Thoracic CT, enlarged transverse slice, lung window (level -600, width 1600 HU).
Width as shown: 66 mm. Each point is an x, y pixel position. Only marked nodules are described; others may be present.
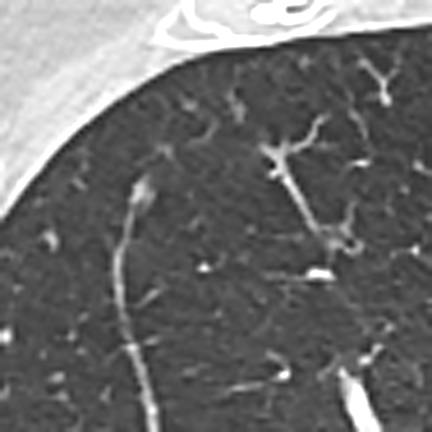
A nodule is seen in the lung; it measures about 5 mm on this slice. Location on the image: (144, 195).